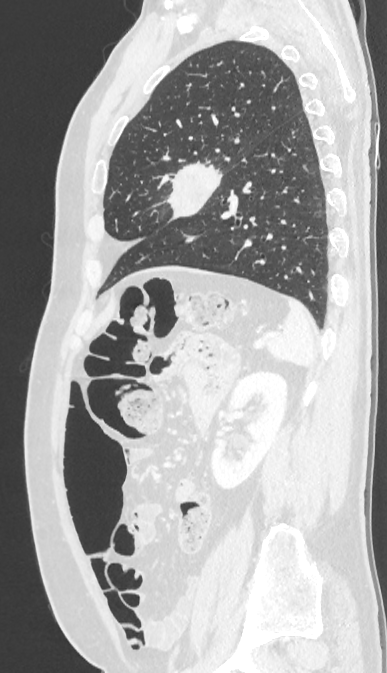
Chest CT, contrast-enhanced, sagittal reconstruction, lung window settings.
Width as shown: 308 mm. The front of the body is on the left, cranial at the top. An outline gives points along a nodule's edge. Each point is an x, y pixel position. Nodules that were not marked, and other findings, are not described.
Findings: A solid mass is seen in the lung; it measures about 5.2 x 3.5 cm on this plane. It is dense throughout, with no ground-glass part. Its edge follows (219, 171) (198, 163) (188, 163) (179, 169) (171, 181) (173, 187) (171, 196) (167, 198) (173, 210) (173, 217) (195, 214) (219, 185) (221, 179).
Conclusion: 5.2 cm solid mass in the lung.